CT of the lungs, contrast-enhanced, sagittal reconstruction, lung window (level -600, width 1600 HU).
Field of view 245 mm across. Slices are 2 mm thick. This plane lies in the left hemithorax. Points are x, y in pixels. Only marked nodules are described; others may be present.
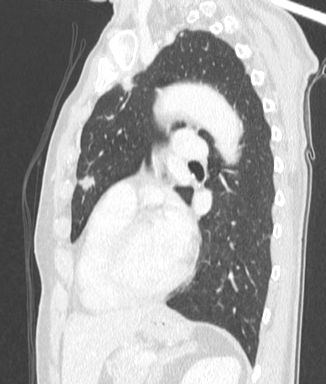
FINDINGS: Three nodules are seen on this plane. (1) Solid nodule, 1.4 x 1.2 cm, in the left mid lung, anteriorly, at (87, 183). (2) Nodule, 0.4 x 0.3 cm, in the left upper lung, anterior, at (112, 115). (3) 1.1 x 0.8 cm lesion in the upper zone of the left lung, anterior, at (126, 86).
Impression: Three pulmonary nodules, the largest 1.4 cm on this plane.